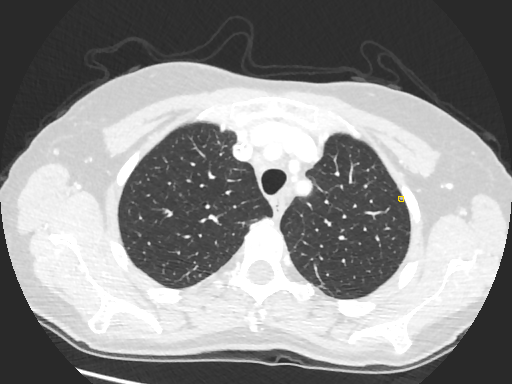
CT of the chest, axial image, lung window.
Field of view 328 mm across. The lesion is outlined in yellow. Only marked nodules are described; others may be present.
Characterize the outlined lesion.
Nodule in the left upper zone, against the costal pleura, about 0.3 x 0.3 cm.